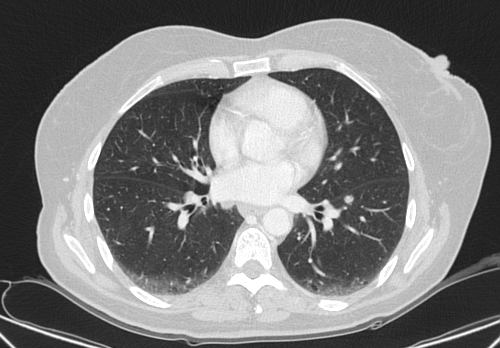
CT of the chest, six axial slices from top to bottom, lung window (level -450, width 1500 HU).
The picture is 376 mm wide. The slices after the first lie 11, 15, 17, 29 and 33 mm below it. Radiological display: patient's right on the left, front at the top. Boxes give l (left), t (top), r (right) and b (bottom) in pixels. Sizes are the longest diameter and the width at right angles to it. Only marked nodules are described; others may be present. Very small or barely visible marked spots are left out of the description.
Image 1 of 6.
This slice shows a nodule of about 8 x 5 mm in the left lung. Its bounding box is l=344, t=197, r=353, b=202.
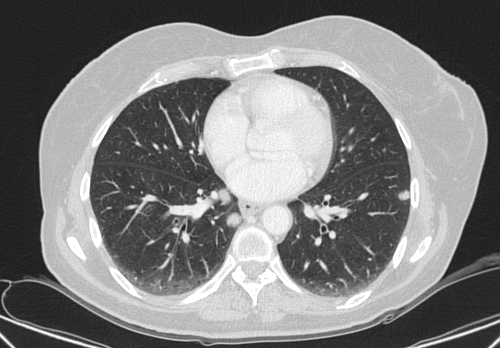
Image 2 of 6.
This slice shows at least two nodules. (1) 13 x 10 mm solid lesion in the right lung, within l=219, t=189, r=230, b=205. (2) Nodule, 9 mm, in the left lower zone, against the costal pleura, within l=399, t=190, r=409, b=200.
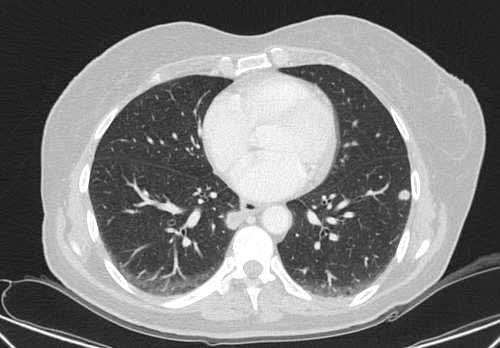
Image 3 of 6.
A nodule is seen in the left lower zone; it measures about 9 x 7 mm on this slice. Its bounding box is l=398, t=191, r=409, b=200.
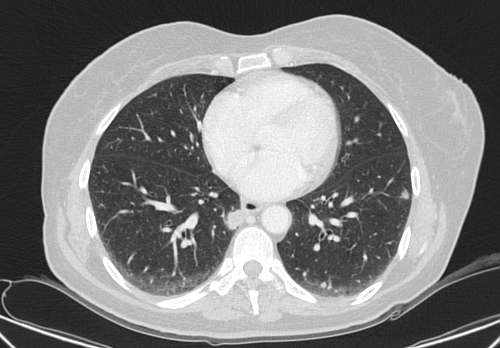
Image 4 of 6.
There is a nodule in the left lower zone, measuring about 7 x 5 mm. This slice passes near its lower edge. Location on the image: l=402, t=189, r=409, b=198.
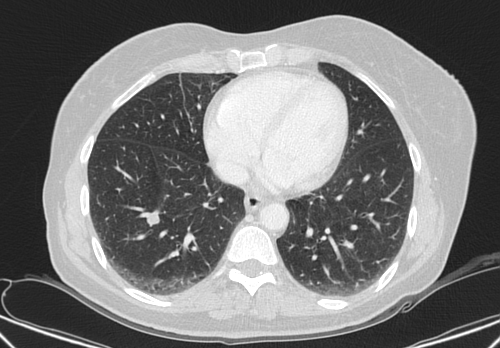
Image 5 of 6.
A solid nodule is seen in the right lung, away from the chest wall; it measures about 10 x 7 mm on this slice. Position: l=148, t=215, r=159, b=224.
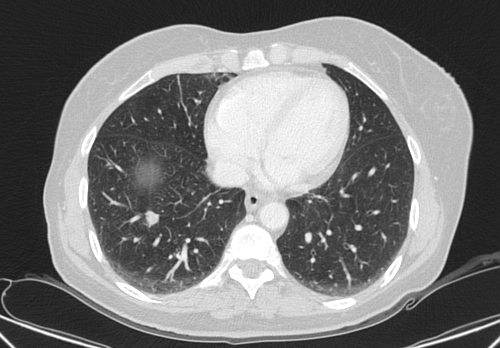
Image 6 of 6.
There is a solid nodule in the right lung, away from the chest wall, measuring about 11 x 10 mm. It is of uniform soft-tissue density and hides the vessels within it. Its bounding box is l=145, t=213, r=158, b=225.
IMPRESSION: Multiple pulmonary nodules in both lungs.